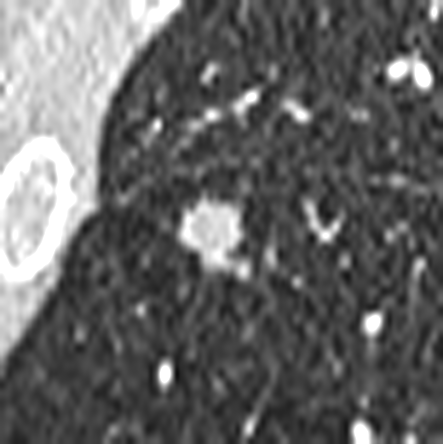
Thoracic CT, enlarged coronal reconstruction, lung window.
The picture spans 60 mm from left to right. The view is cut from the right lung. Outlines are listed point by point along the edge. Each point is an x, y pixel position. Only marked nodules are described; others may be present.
- Findings: A rounded solid pulmonary nodule is seen in the right lung; it measures about 0.8 x 0.7 cm on this plane.
- Appearance: It is of uniform soft-tissue density and hides the vessels within it.
- Position: 205,204 189,218 186,236 204,257 224,258 237,240 237,217 225,204.
- Impression: Solid pulmonary nodule in the right lung, 0.8 cm.